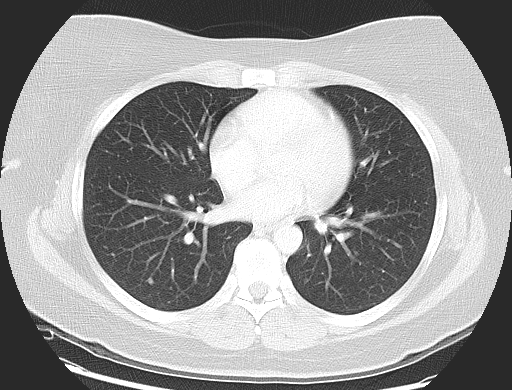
CT of the lungs, transverse slice, lung window.
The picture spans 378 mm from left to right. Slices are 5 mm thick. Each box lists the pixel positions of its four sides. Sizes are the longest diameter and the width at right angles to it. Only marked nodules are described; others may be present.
There is a lung nodule in the right lower zone, posterior, measuring about 6 mm. Location on the image: left=148, top=278, right=154, bottom=285.